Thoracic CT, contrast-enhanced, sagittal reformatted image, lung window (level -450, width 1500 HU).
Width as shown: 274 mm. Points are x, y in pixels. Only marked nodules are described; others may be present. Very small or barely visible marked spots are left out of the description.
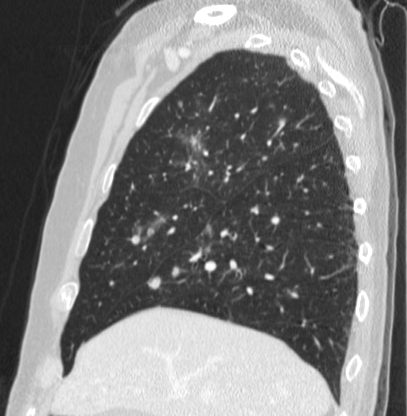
This plane shows at least three nodules. (1) 1.0 x 0.8 cm solid nodule in the lower lung, at (156, 282). (2) 0.7 x 0.6 cm nodule in the lower zone, at (175, 270). (3) Nodule, 0.3 x 0.2 cm, in the upper lung, at (180, 104).